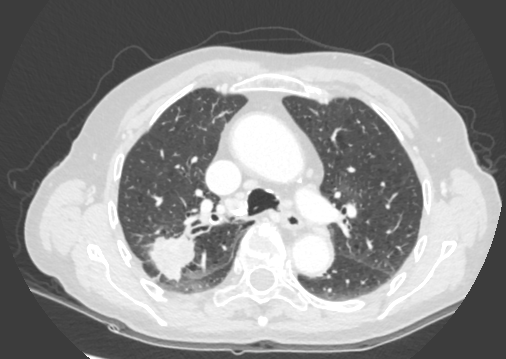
CT of the lungs with intravenous contrast, axial image at the level of the upper lung zones, lung window settings.
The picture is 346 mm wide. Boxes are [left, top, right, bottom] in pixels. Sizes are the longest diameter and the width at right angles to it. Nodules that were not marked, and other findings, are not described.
On this image: This slice shows a lobulated or irregular solid lung mass of about 40 x 30 mm in the right upper zone, posteriorly. Location on the image: [150, 225, 194, 281].
Impression: 40 mm solid lung mass in the upper zone of the right lung.